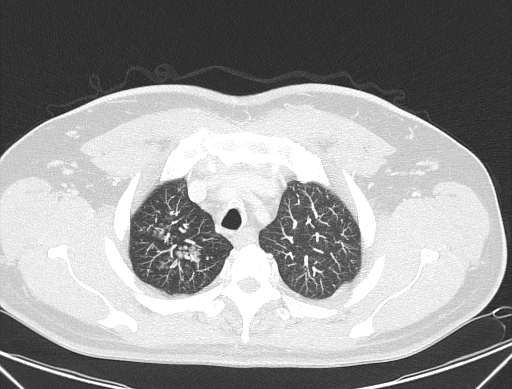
CT of the lungs with intravenous contrast, axial MIP over 8 mm, lung window.
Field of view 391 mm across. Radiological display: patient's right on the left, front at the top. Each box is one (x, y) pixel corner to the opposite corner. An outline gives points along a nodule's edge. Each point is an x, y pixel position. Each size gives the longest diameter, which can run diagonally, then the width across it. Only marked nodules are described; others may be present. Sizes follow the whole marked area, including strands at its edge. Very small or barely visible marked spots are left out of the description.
At least three nodules are seen on this projection. (1) 0.4 x 0.3 cm nodule in the right upper zone, posterior, within (160, 261) to (166, 265). (2) 0.5 x 0.4 cm nodule in the right upper lung, at (167, 238). (3) 2.1 x 1.4 cm irregular nodule or cluster of touching nodules in the upper zone of the right lung, outline 201,252 194,245 183,248 179,246 180,250 175,251 178,258 183,259 185,253 182,251 188,250 191,254 188,259 196,262 200,261 198,258.